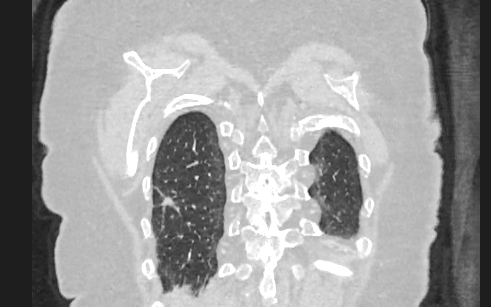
Thoracic CT, contrast-enhanced, coronal reconstruction, lung window (level -450, width 1500 HU).
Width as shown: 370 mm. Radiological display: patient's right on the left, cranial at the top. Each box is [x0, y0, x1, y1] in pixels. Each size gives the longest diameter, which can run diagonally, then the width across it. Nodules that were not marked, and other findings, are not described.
{"findings": "A solid nodule is seen in the right lower lobe; it measures about 7 mm on this plane.", "position": "It lies within [164, 197, 172, 203]."}